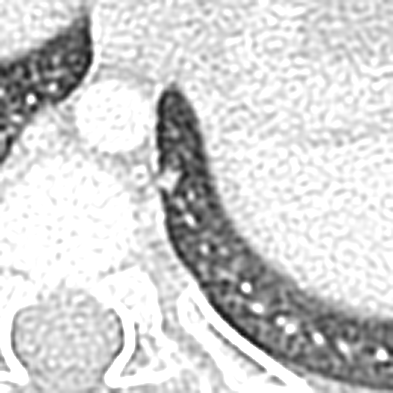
CT of the lungs, targeted transverse slice, lung window settings.
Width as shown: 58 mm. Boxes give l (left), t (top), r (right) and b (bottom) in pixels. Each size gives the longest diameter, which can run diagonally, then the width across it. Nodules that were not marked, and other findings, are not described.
{"findings": "There is a nodule in the lung, measuring about 4 mm.", "position": "Its bounding box is l=160, t=168, r=179, b=194."}